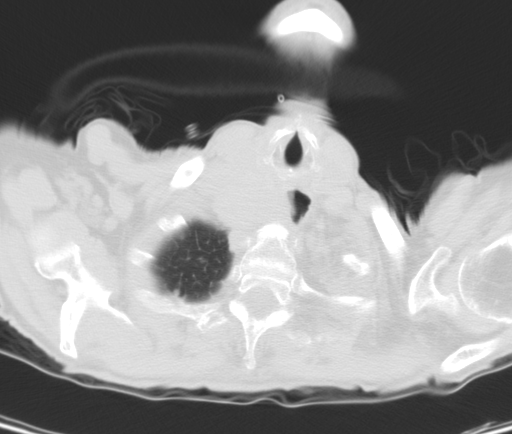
CT of the lungs without contrast, series of six axial images, cranial to caudal, lung window.
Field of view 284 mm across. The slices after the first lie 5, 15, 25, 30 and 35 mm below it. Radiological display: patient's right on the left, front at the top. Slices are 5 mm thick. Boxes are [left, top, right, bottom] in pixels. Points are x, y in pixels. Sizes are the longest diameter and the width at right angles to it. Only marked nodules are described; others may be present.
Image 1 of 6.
This slice shows a lung nodule of about 0.4 x 0.4 cm in the lung, posterior, in contact with the chest wall pleura. Its bounding box is [173, 288, 179, 295].
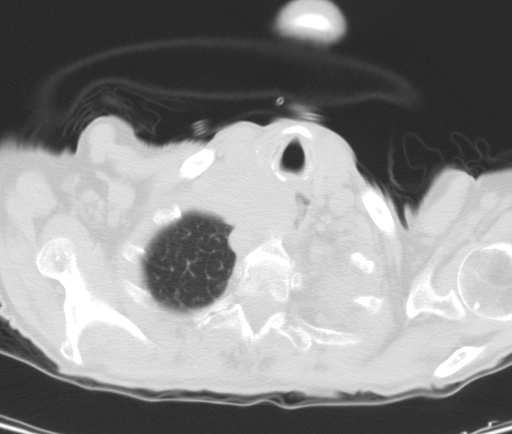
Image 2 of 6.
Lung nodule in the lung, posteriorly, in contact with the chest wall pleura, about 0.4 x 0.4 cm. It lies within [174, 289, 180, 296].
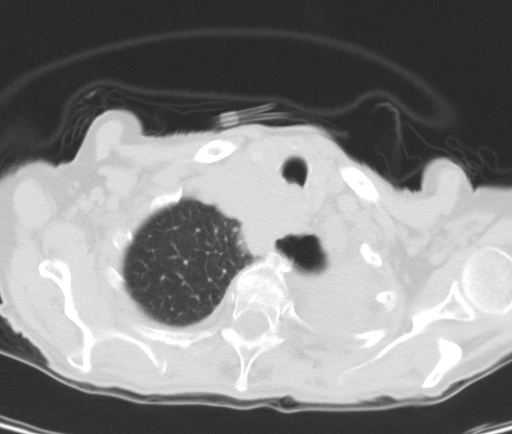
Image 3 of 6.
A lung nodule is seen in the lung, anterior; it measures about 0.4 x 0.3 cm on this slice. Its bounding box is [231, 227, 238, 231].
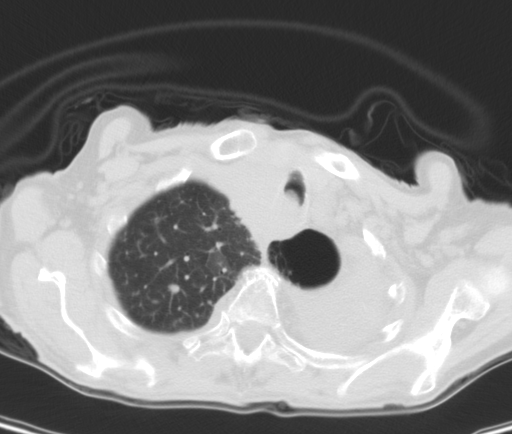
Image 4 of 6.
This slice shows two pulmonary nodules. (1) Lung nodule, 0.5 x 0.4 cm, in the right lung, anterior, within [154, 217, 160, 225]. (2) Lung nodule, 0.7 x 0.5 cm, in the right lung, posteriorly, surrounded by aerated lung, within [168, 285, 179, 293].
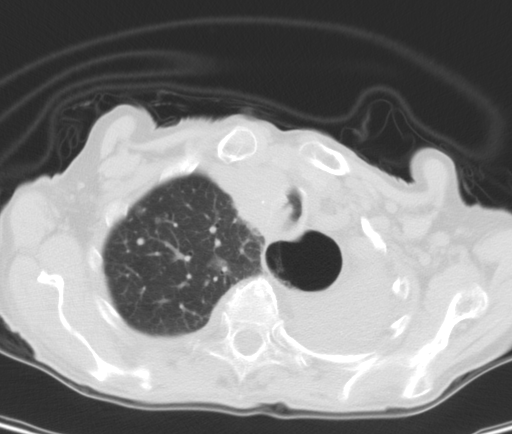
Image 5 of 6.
There are five pulmonary nodules on this slice. (1) 0.5 x 0.5 cm lung nodule in the right lung, within [136, 237, 145, 245]. (2) Lung nodule, 0.5 x 0.4 cm, in the right lung, anteriorly, within [137, 208, 145, 215]. (3) 0.4 x 0.4 cm lung nodule in the right lung, anterior, within [155, 218, 161, 223]. (4) Lung nodule, 0.3 x 0.2 cm, in the right lung, anterior, away from the chest wall, at (167, 215). (5) Lung nodule, 1.1 x 0.9 cm, surrounded by aerated lung, within [208, 255, 226, 270].
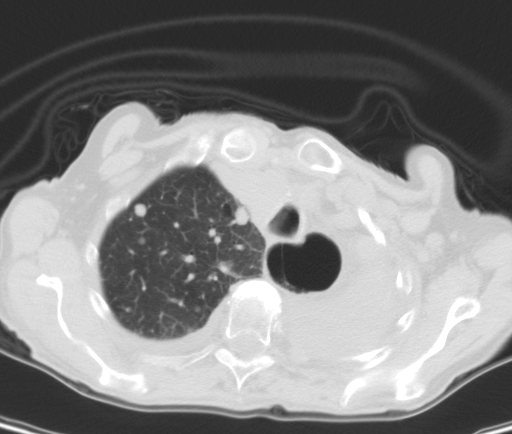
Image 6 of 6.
Five nodules are seen on this slice. (1) Lung nodule, 0.4 x 0.4 cm, in the right lung, posteriorly, subpleural, within [125, 307, 132, 312]. (2) Lung nodule, 0.8 x 0.8 cm, in the right lung, anterior, subpleural, within [134, 203, 147, 217]. (3) 0.4 x 0.4 cm lung nodule in the right lung, within [139, 237, 145, 244]. (4) 0.4 x 0.3 cm lung nodule, posterior, close to the pleura, at (198, 309). (5) 1.2 x 0.9 cm lung nodule, within [234, 206, 249, 226].
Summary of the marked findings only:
These slices show multiple nodules.